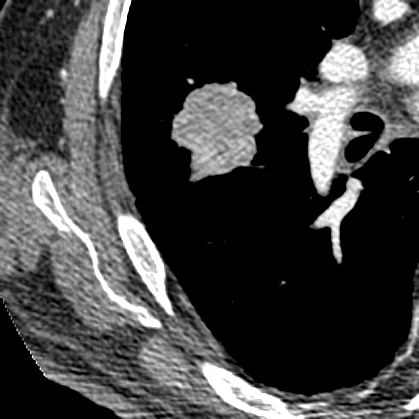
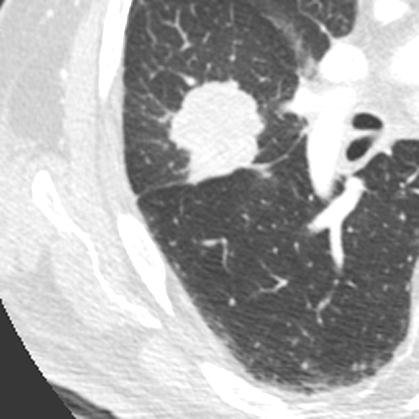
Thoracic CT, enlarged axial image, shown in a soft-tissue window and a lung window.
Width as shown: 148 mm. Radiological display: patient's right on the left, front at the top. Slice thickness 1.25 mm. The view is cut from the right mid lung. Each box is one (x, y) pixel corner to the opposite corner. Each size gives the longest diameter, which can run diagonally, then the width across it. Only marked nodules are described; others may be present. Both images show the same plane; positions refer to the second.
Solid mass in the right mid zone, surrounded by aerated lung, about 38 x 32 mm. It is of soft-tissue attenuation, about 90 HU. Location on the image: (171, 82) to (263, 181). A lung mass over 3 cm is treated as cancer until proven otherwise and usually needs PET/CT and tissue sampling.